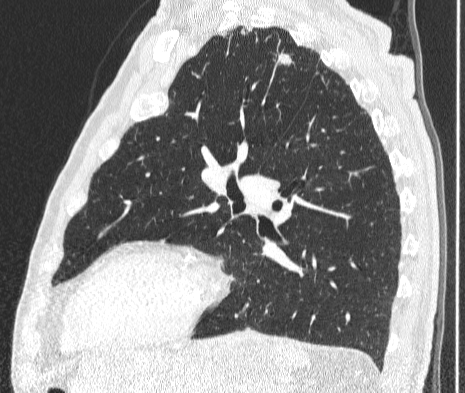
Chest CT with intravenous contrast, sagittal reconstruction, lung window.
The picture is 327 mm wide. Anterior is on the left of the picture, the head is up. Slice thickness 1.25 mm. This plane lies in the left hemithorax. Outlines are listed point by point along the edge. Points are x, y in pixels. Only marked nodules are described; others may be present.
FINDINGS: This plane shows a solid nodule of about 12 by 8 mm in the left lung, posterior. It is dense throughout, with no ground-glass part. Outline: 276,64 288,64 292,60 289,57 289,54 280,54 276,61.